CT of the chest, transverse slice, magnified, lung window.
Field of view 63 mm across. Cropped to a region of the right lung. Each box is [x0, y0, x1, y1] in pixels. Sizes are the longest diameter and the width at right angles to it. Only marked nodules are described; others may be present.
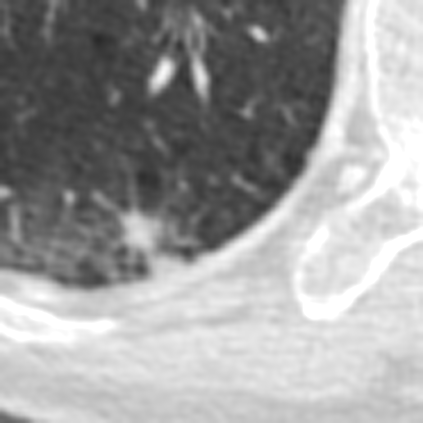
Findings: A lung nodule is seen in the right lung; it measures about 0.5 x 0.3 cm on this slice. Its bounding box is [128, 218, 149, 245].